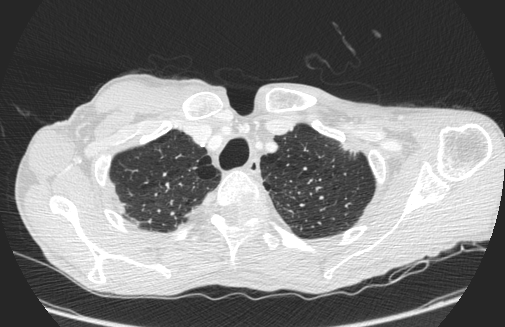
Thoracic CT, axial image, lung window (level -500, width 1500 HU).
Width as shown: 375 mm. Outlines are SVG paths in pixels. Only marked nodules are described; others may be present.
On this image: This slice shows a solid nodule of about 1.5 x 0.7 cm in the left upper lobe, anteriorly. This slice passes near its upper edge. Its outline runs through M341 145L342 149L349 151L355 156L360 152L358 149L353 146Z.